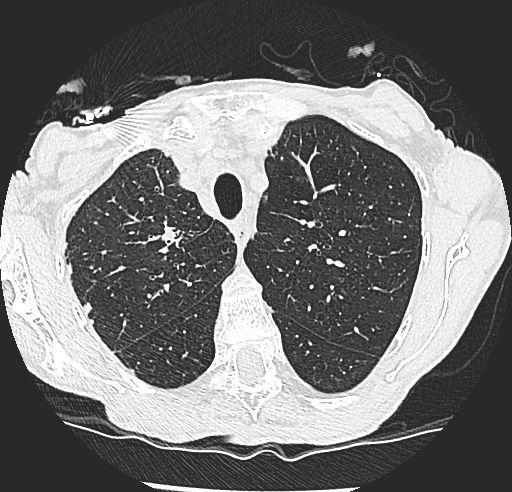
Thoracic CT, whole-chest slice followed by magnified views.
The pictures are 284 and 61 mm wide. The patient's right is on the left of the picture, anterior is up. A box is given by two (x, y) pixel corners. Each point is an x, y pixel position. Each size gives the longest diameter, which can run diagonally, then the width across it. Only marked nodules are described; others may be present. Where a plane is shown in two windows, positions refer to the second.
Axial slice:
At least three nodules are seen on this slice. (1) 6 by 3 mm solid lesion in the right lung, at (68, 268). (2) 12 by 5 mm irregular nodule or cluster of touching nodules in the right lung, within (83, 303)-(93, 323). (3) Solid nodule, 8 by 6 mm, in the right lung, away from the chest wall, within (163, 229)-(174, 241).
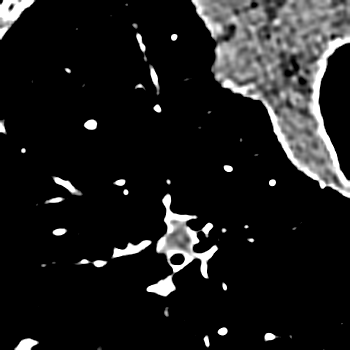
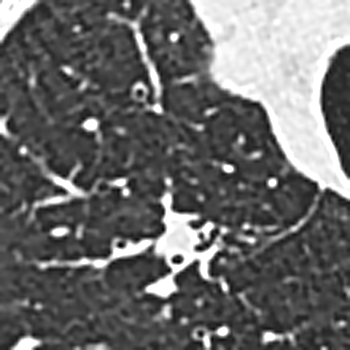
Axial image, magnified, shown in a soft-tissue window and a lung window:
A solid nodule is seen in the lung, away from the chest wall; it measures about 8 by 6 mm on this slice. It is dense throughout, with no ground-glass part. Position: (159, 220)-(196, 259).
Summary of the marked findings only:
These slices show multiple nodules in the right lung.